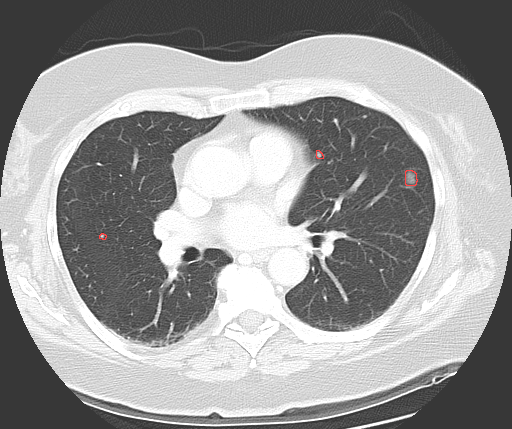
Chest CT, axial image, lung window settings.
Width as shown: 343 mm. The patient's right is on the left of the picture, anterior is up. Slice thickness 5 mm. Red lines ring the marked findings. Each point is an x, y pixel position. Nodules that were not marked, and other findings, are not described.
This slice shows three pulmonary nodules. (1) 4 mm lung nodule in the right mid zone, away from the chest wall, at (102, 236). (2) 5 by 3 mm lung nodule in the left mid lung, anterior, at (319, 155). (3) 10 by 8 mm lung nodule in the mid zone of the left lung, peripheral, at (410, 176).